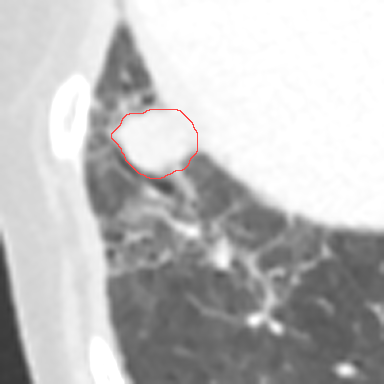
CT of the lungs, transverse slice, magnified, lung window (level -600, width 1500 HU).
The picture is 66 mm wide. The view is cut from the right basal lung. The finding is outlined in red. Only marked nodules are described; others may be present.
- Findings: This slice shows a solid lung nodule of about 1.4 x 1.2 cm in the right basal zone.
- Appearance: It is of uniform soft-tissue density and hides the vessels within it.
- Impression: Right basal lung: solid lung nodule, 1.4 cm.